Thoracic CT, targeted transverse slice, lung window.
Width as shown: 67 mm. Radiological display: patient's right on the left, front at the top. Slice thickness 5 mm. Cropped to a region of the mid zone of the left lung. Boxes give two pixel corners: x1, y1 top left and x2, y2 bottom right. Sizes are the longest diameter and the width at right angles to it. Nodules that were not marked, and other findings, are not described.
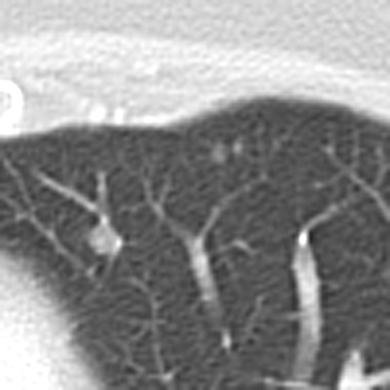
This slice shows a nodule of about 7 mm in the left mid zone. Location on the image: x1=86 y1=226 x2=127 y2=260.